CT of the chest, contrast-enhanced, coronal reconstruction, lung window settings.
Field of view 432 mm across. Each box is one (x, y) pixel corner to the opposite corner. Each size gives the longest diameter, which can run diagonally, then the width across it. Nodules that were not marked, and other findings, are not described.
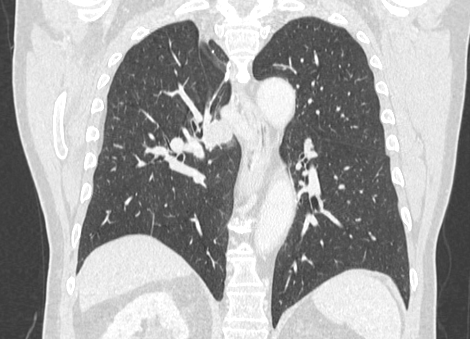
There is a solid mass in the mid zone of the right lung, measuring about 33 by 27 mm. It is of uniform soft-tissue density and hides the vessels within it. It lies within (203, 121) to (232, 147).